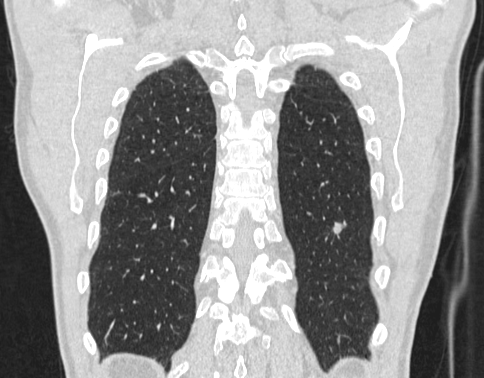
CT of the chest, contrast-enhanced, coronal reformat, lung window (level -450, width 1500 HU).
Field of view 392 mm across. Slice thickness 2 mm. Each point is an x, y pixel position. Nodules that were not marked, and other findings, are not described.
FINDINGS: This plane shows a solid nodule of about 11 x 8 mm in the lower zone of the left lung. Position: (339, 226).